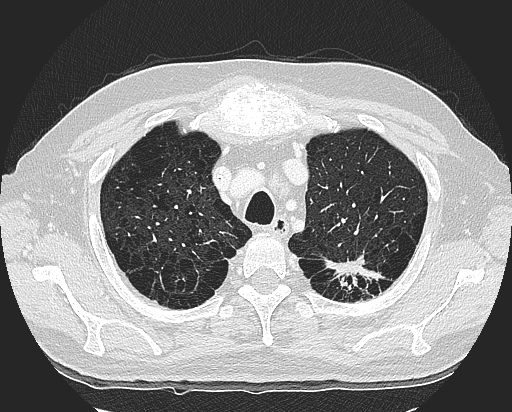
CT of the lungs with intravenous contrast, transverse slice, lung window.
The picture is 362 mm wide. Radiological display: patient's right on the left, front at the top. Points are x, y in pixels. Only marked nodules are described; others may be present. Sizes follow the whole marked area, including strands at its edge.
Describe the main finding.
There is a solid mass in the left upper zone, posteriorly, close to the pleura, measuring about 47 by 22 mm.
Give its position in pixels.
Location on the image: (350, 269).